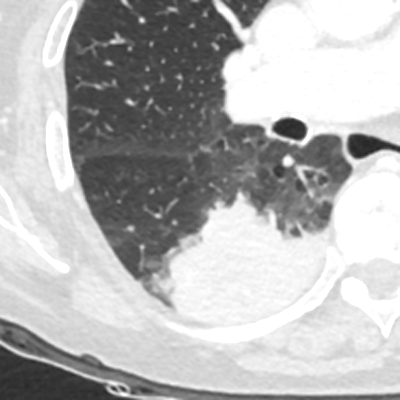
Chest CT, targeted transverse slice, lung window settings.
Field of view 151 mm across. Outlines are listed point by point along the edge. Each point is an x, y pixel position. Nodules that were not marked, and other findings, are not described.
FINDINGS: Solid mass in the lung, about 69 by 48 mm. It is of uniform soft-tissue density and hides the vessels within it. Its outline runs through 332,229 286,237 238,193 231,207 216,203 208,211 198,238 173,255 170,273 159,288 172,292 169,298 176,311 215,324 273,315 318,278.